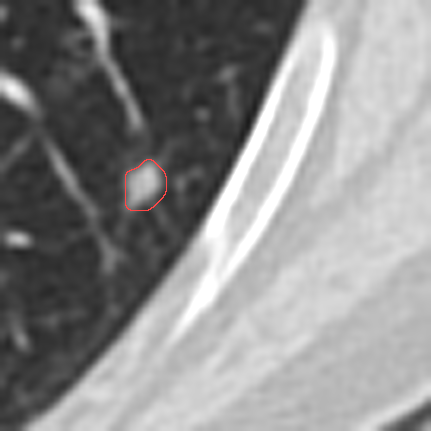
CT of the lungs, axial slice, magnified, lung window (level -450, width 1500 HU).
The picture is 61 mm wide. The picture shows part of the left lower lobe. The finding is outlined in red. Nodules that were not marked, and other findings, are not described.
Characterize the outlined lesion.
Nodule in the left lower lobe, about 7 mm.